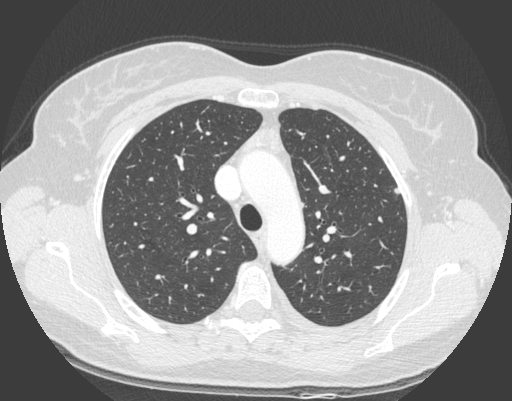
Chest CT, contrast-enhanced, six axial slices from top to bottom, lung window (level -600, width 1600 HU).
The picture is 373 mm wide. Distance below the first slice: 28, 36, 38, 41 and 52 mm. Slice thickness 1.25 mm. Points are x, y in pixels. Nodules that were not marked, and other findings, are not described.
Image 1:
Nodule in the upper zone of the left lung, against the costal pleura, about 6 by 4 mm. Position: (397, 190).
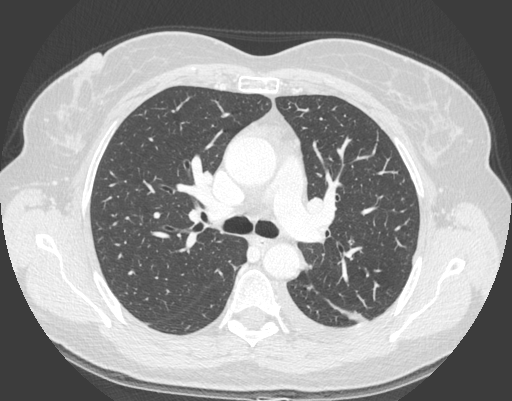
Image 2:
Nodule in the left lung, posteriorly, away from the chest wall, about 6 by 4 mm. Location on the image: (311, 287).
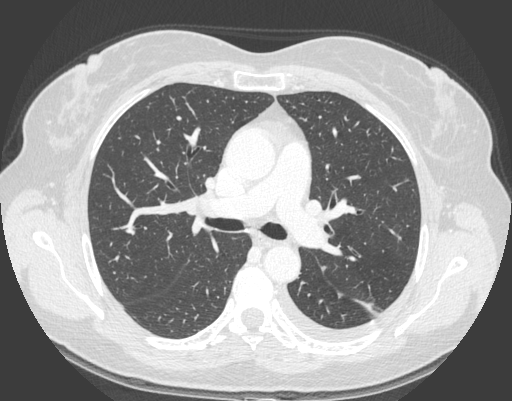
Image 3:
A nodule is seen in the left mid zone, posterior, away from the chest wall; it measures about 5 mm on this slice. It lies at (324, 268).
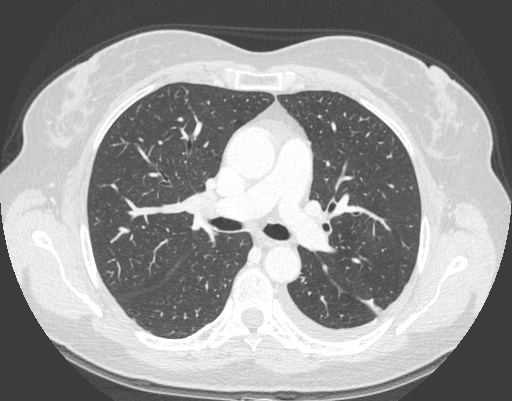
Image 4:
Nodule in the left mid zone, posteriorly, surrounded by aerated lung, about 6 mm. Position: (325, 268).
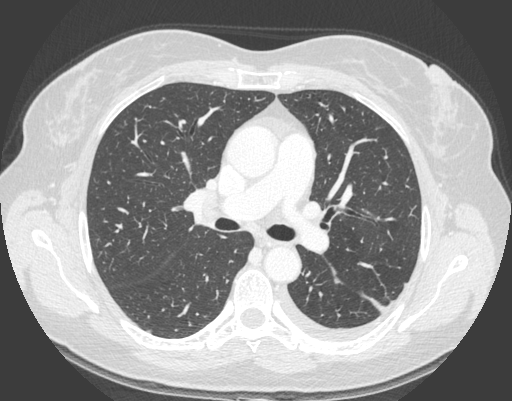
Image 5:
Nodule in the left mid lung, posteriorly, away from the chest wall, about 5 mm. It lies at (336, 281).
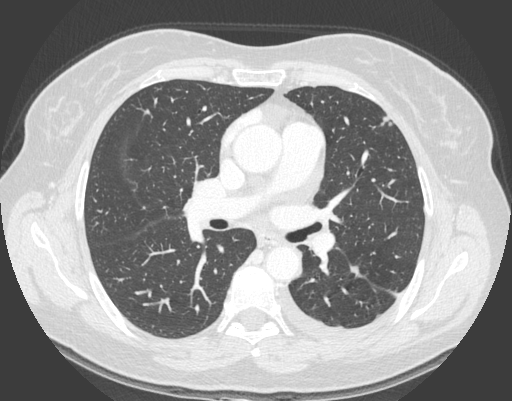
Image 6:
At least two nodules are seen on this slice. (1) Solid nodule, 9 by 6 mm, in the left mid lung, posteriorly, at (354, 269). (2) Cluster of touching nodules or irregular nodule, 9 by 5 mm, in the mid zone of the left lung, anteriorly, in contact with the chest wall pleura, at (386, 119).
IMPRESSION: These slices show multiple nodules in the left lung.